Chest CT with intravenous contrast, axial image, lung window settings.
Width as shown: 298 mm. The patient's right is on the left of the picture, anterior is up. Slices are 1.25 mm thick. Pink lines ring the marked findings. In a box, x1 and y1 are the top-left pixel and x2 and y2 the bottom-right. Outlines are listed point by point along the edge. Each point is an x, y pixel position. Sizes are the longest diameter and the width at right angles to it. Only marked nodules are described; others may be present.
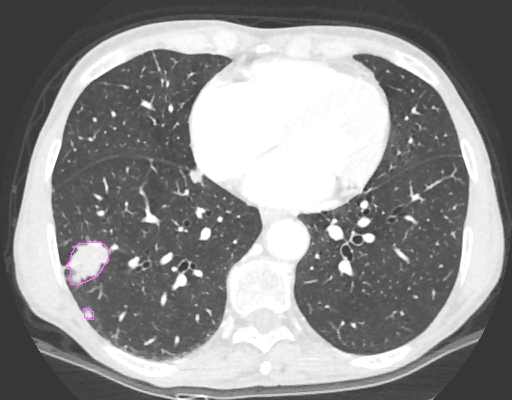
Findings: This slice shows two pulmonary nodules. (1) 29 by 20 mm solid nodule in the lower zone of the right lung, outline 100,243 79,244 72,253 71,260 67,265 71,267 71,283 79,283 97,274 107,260 107,250. (2) Nodule, 7 by 5 mm, in the right lower zone, posterior, against the costal pleura, within x1=84 y1=309 x2=92 y2=318.
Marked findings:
Two pulmonary nodules in the right lung, the largest 29 mm on this slice.